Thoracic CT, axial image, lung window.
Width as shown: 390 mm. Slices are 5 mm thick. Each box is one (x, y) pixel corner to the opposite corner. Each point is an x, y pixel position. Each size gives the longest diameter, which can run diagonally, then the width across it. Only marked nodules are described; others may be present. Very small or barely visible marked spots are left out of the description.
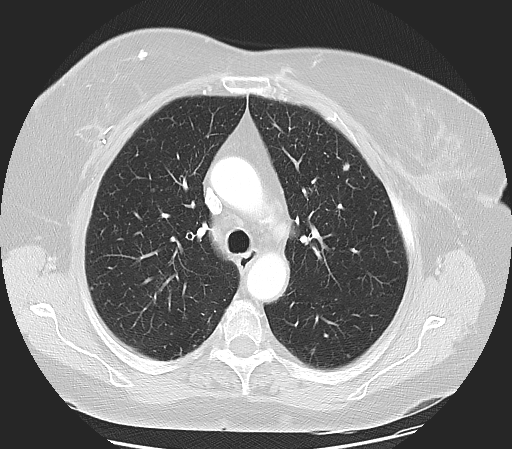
- Findings: This slice shows at least three nodules. (1) Nodule, 0.3 x 0.3 cm, in the right upper lung, posterior, at (92, 288). (2) 0.2 x 0.2 cm nodule in the right upper lung, posteriorly, against the mediastinum or hilum, at (204, 337). (3) 0.7 x 0.5 cm nodule in the left upper lung, anteriorly, within (343, 163) to (349, 171).
- Impression: Multiple pulmonary nodules in both lungs, up to 0.7 cm here.